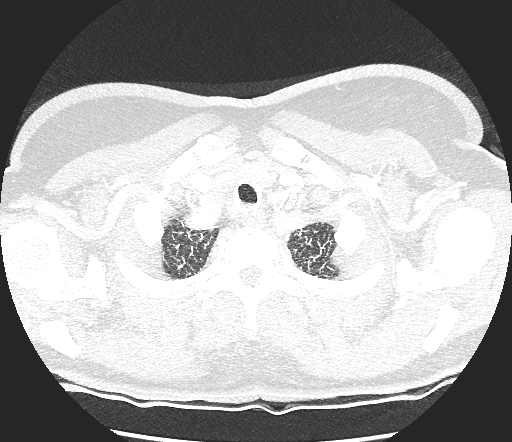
Chest CT with intravenous contrast, 10 mm axial MIP, lung window settings.
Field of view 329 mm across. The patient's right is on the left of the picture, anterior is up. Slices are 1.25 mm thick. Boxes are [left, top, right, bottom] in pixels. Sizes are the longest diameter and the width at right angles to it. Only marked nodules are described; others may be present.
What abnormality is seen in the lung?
A nodule is seen in the right apical zone, posterior; it measures about 0.6 x 0.3 cm on this projection.
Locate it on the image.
It lies within [178, 263, 184, 269].